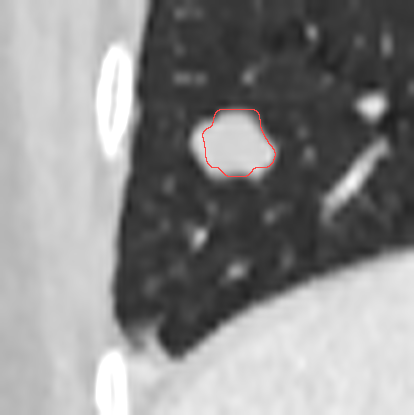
Thoracic CT, coronal reformatted image, magnified, lung window settings.
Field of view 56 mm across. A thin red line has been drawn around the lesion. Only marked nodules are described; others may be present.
A solid nodule is seen in the lung; it measures about 10 by 9 mm on this plane. It is of uniform soft-tissue density and hides the vessels within it.